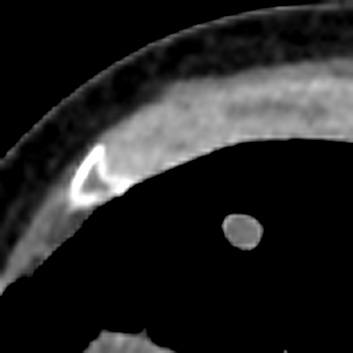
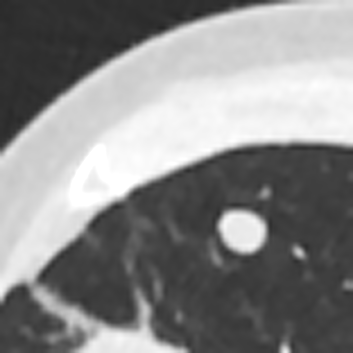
CT of the chest, targeted axial image, shown in a soft-tissue window and a lung window.
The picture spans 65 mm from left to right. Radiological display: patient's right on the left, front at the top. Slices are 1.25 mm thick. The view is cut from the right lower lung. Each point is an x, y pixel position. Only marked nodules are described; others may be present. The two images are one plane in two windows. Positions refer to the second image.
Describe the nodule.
A solid pulmonary nodule is seen in the lower zone of the right lung; it measures about 9 mm on this slice.
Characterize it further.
It is of uniform soft-tissue density and hides the vessels within it.
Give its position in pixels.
It lies at (245, 234).